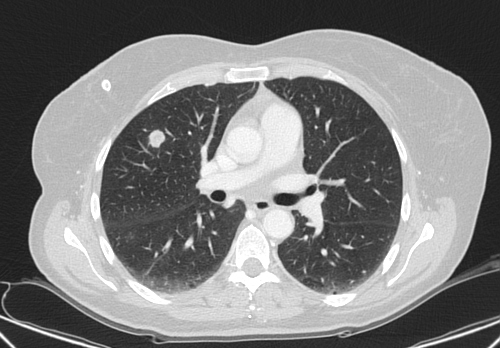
CT of the lungs, an overview slice, then enlarged views.
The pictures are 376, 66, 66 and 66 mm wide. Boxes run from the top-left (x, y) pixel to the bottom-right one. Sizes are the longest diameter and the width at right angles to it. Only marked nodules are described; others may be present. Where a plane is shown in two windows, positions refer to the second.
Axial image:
There is a solid pulmonary nodule in the right mid lung, anterior, surrounded by aerated lung, measuring about 1.4 x 1.3 cm. Position: (149, 130) to (165, 147).
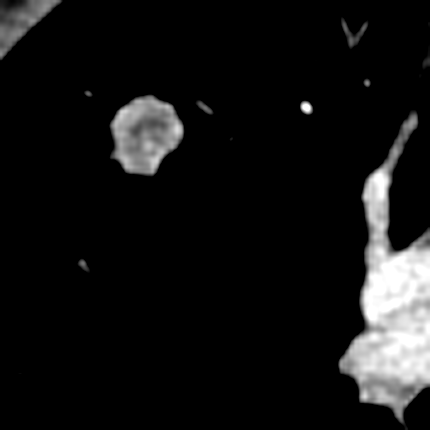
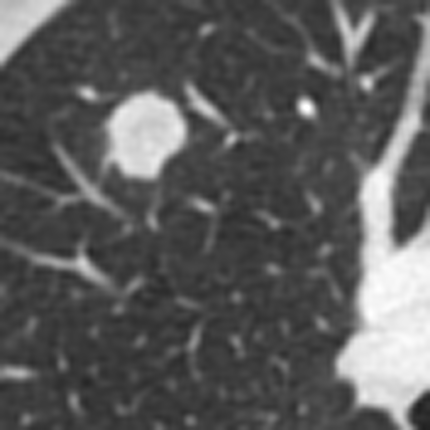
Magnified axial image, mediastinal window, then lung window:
There is a solid pulmonary nodule in the right mid lung, away from the chest wall, measuring about 1.4 x 1.3 cm. It is of soft-tissue attenuation, about 30 HU. It lies within (110, 93) to (190, 180).
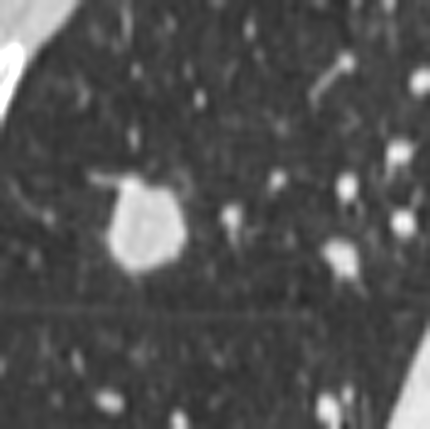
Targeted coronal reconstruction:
This plane shows a solid pulmonary nodule of about 1.4 x 1.3 cm in the right mid lung. Position: (110, 189) to (189, 272).
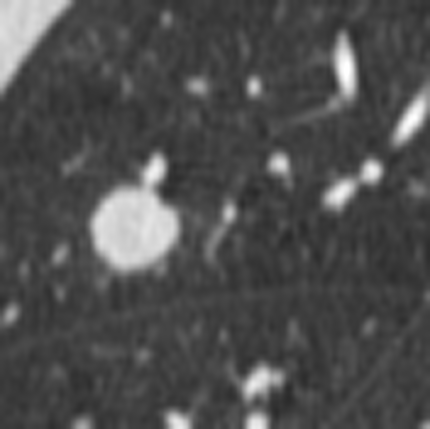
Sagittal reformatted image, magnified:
There is a solid pulmonary nodule in the right mid lung, measuring about 1.4 x 1.3 cm. Position: (97, 189) to (181, 272).
IMPRESSION: Solid pulmonary nodule in the right mid lung. It is 1.4 x 1.3 cm at its widest and spans 13 mm craniocaudally.